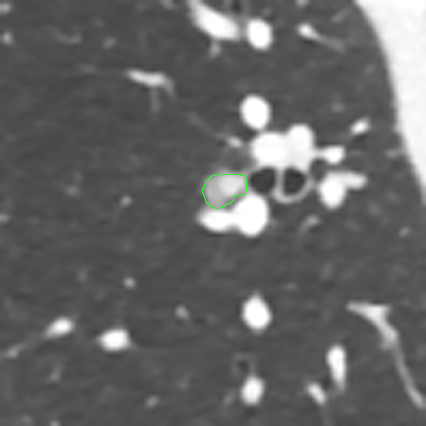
CT of the lungs, targeted axial image, lung window (level -600, width 1500 HU).
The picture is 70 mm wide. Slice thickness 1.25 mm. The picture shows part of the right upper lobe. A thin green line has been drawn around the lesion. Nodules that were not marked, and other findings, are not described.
On this image: Solid lesion in the right upper lobe, about 7 by 5 mm.